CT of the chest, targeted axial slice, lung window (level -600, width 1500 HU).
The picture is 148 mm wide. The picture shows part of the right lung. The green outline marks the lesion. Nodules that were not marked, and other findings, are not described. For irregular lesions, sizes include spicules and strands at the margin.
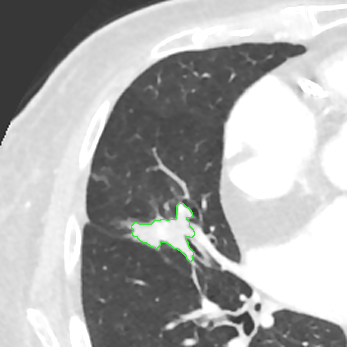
A lobulated or irregular solid lung mass is seen in the right lung, away from the chest wall; it measures about 2.8 x 2.2 cm on this slice. It is of uniform soft-tissue density and hides the vessels within it.